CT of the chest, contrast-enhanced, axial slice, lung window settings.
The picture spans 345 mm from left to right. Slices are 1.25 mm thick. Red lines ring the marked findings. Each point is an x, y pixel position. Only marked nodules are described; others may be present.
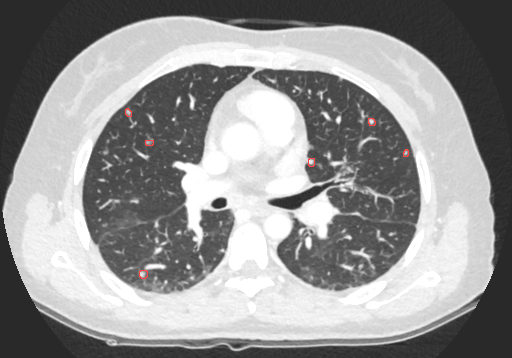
Six nodules are seen on this slice. (1) Lung nodule, 5 x 3 mm, in the right mid zone, anterior, subpleural, at (128, 112). (2) Lung nodule, 5 mm, in the mid zone of the right lung, posteriorly, subpleural, at (143, 274). (3) 4 mm lung nodule in the right mid lung, at (147, 142). (4) 5 mm lung nodule in the left mid lung, against the mediastinum or hilum, at (311, 162). (5) Lung nodule, 4 mm, in the left mid lung, anteriorly, at (371, 121). (6) 4 mm lung nodule in the left mid lung, at (406, 152).